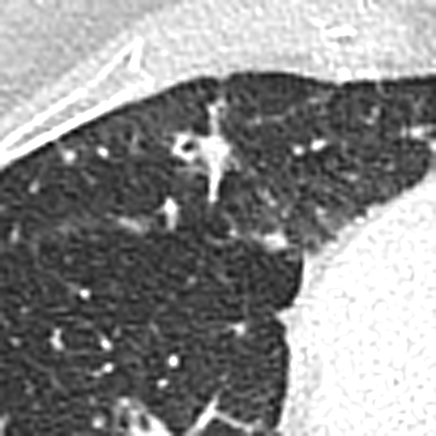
Chest CT, enlarged transverse slice, lung window.
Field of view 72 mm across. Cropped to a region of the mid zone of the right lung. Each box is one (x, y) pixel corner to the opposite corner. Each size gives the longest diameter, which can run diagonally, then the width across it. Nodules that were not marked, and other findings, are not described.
Description: This slice shows a solid pulmonary nodule of about 0.5 x 0.5 cm in the right mid lung. Its bounding box is (205, 141) to (230, 166).